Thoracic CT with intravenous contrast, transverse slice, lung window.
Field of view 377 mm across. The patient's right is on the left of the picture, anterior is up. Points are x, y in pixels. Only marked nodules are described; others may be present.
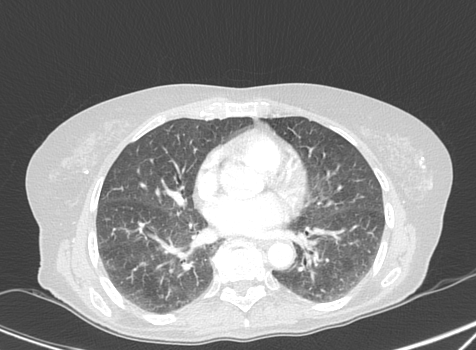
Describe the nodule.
This slice shows a nodule of about 0.4 x 0.4 cm in the right lung, posteriorly, away from the chest wall.
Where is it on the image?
Position: (171, 270).